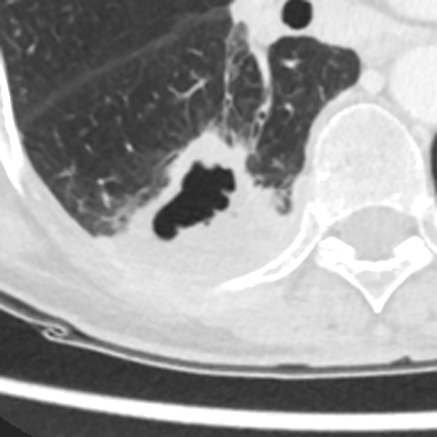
Thoracic CT, magnified axial slice, lung window settings.
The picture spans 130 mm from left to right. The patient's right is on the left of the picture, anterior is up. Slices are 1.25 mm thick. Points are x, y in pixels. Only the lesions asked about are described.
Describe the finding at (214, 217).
Cavitating mass, about 63 by 46 mm. It contains an air-filled cavity.